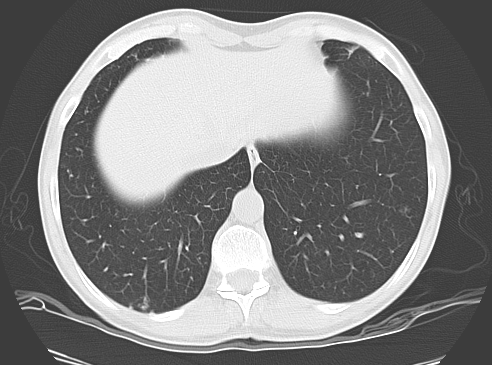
CT of the chest, non-contrast, whole-chest slice followed by magnified views.
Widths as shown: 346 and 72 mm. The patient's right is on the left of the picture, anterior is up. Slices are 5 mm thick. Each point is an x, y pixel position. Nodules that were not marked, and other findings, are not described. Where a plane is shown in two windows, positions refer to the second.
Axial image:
At least two nodules are seen on this slice. (1) Nodule, 4 mm, in the right lower lung, posterior, at (130, 307). (2) Irregular nodule or cluster of touching nodules, 10 x 9 mm, in the right lower lobe, posteriorly, in contact with the chest wall pleura, at (146, 305).
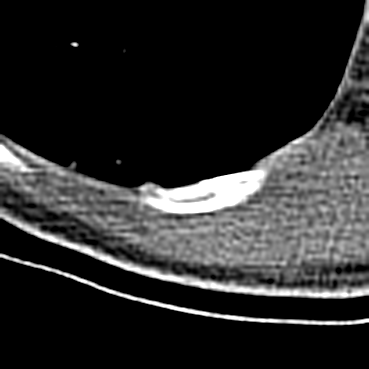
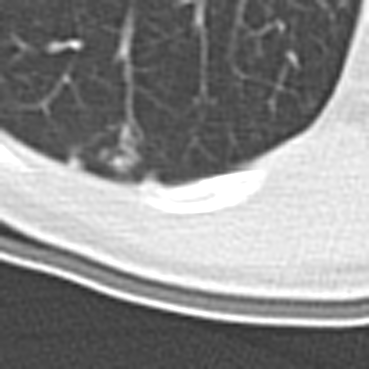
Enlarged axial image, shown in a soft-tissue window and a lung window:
This slice shows at least three nodules. (1) Nodule, 4 mm, in the right lung, at (78, 164). (2) Irregular nodule or cluster of touching nodules, 10 x 9 mm, in the right lower lobe, in contact with the chest wall pleura, at (129, 158). (3) 5 mm nodule in the right lower lobe, in contact with the chest wall pleura, at (153, 177).
Impression: These slices show multiple nodules in the right lung.